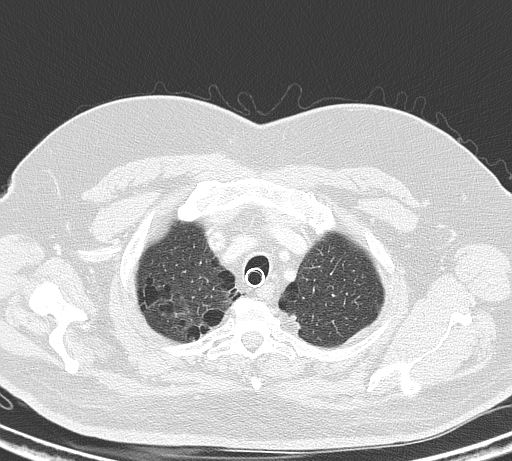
Thoracic CT with intravenous contrast, four axial slices from top to bottom, lung window (level -600, width 1500 HU).
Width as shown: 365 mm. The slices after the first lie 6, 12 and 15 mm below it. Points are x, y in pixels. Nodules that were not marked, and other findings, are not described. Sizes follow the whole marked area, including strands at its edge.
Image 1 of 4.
There is a solid lung nodule in the left upper lobe, posteriorly, measuring about 22 x 9 mm. Position: (291, 320).
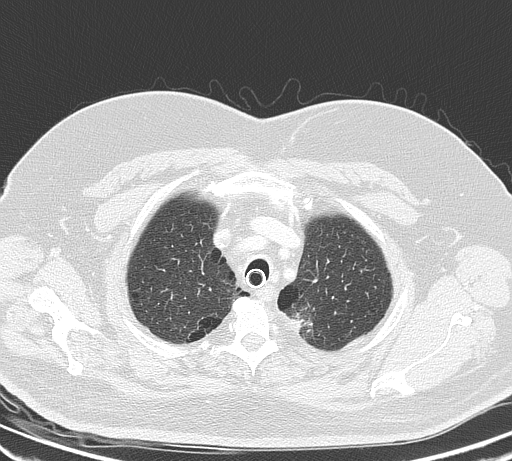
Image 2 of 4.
A solid lung nodule is seen in the left upper lobe, posterior; it measures about 14 x 12 mm on this slice. It lies at (296, 319).
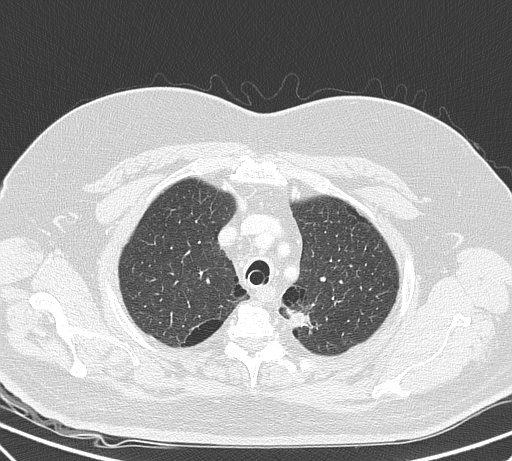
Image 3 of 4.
There is a solid lung nodule in the left upper lobe, posteriorly, against the mediastinum or hilum, measuring about 24 x 15 mm. It is of uniform soft-tissue density and hides the vessels within it. Location on the image: (296, 319).
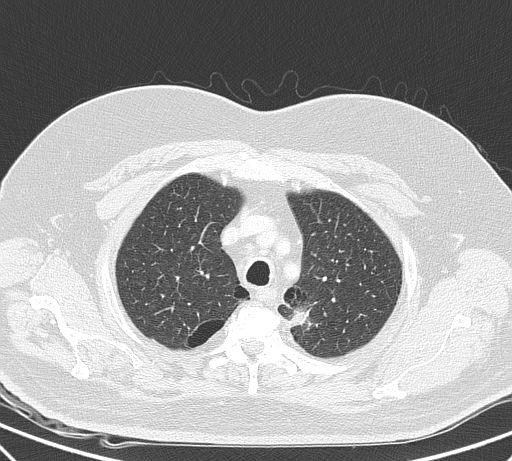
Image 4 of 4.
Solid lung nodule in the left upper lobe, posterior, about 19 x 10 mm. Location on the image: (299, 314).
IMPRESSION: Solid lung nodule in the left upper lobe, up to 24 mm on these images.